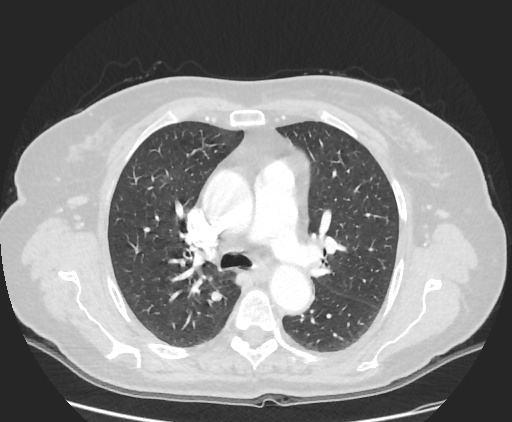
Thoracic CT, contrast-enhanced, six axial slices from top to bottom, lung window settings.
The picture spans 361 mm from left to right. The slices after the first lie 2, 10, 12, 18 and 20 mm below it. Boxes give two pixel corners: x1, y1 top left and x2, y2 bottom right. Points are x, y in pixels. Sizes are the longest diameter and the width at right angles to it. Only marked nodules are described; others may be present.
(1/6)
There are two pulmonary nodules on this slice. (1) Pulmonary nodule, 4 mm, in the upper zone of the right lung, at (210, 279). (2) Pulmonary nodule, 8 mm, in the right lung, posteriorly, away from the chest wall, within x1=212 y1=292 x2=222 y2=301.
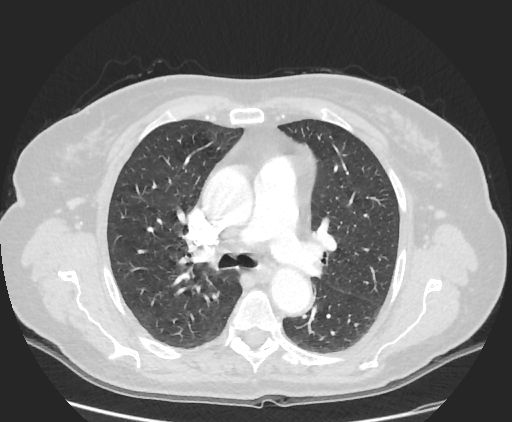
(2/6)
A pulmonary nodule is seen in the right lung, posterior; it measures about 4 mm on this slice. This slice passes near its lower edge. It lies at (214, 296).
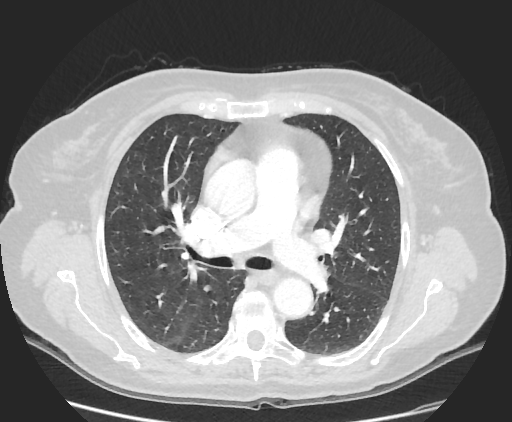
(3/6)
Pulmonary nodule in the mid zone of the right lung, posteriorly, away from the chest wall, about 5 mm. Position: x1=203 y1=285 x2=209 y2=292.
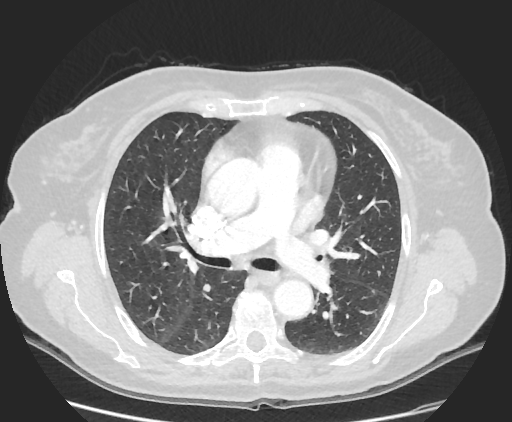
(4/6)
A pulmonary nodule is seen in the right mid zone, posterior, away from the chest wall; it measures about 6 mm on this slice. Location on the image: x1=203 y1=284 x2=211 y2=292.
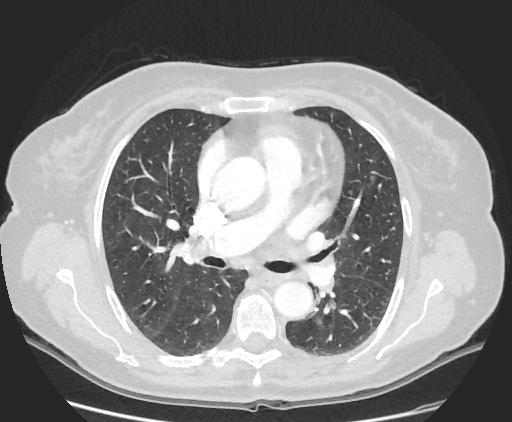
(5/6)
This slice shows a pulmonary nodule of about 5 mm in the left mid lung. It is larger on the slices below. It lies at (372, 178).
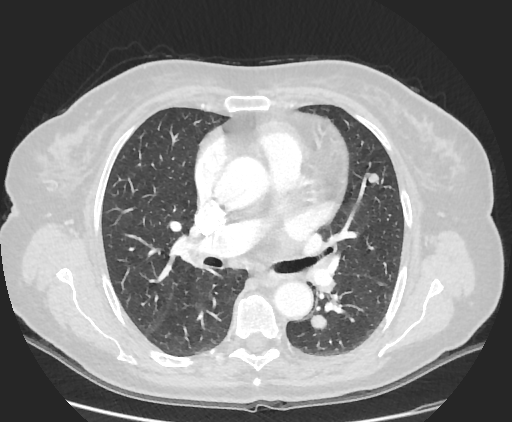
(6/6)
There are two pulmonary nodules on this slice. (1) Pulmonary nodule, 12 by 12 mm, in the mid zone of the left lung, posterior, within x1=312 y1=315 x2=328 y2=330. (2) 8 mm pulmonary nodule in the left mid lung, within x1=368 y1=173 x2=378 y2=182.
IMPRESSION: These slices show multiple nodules in both lungs.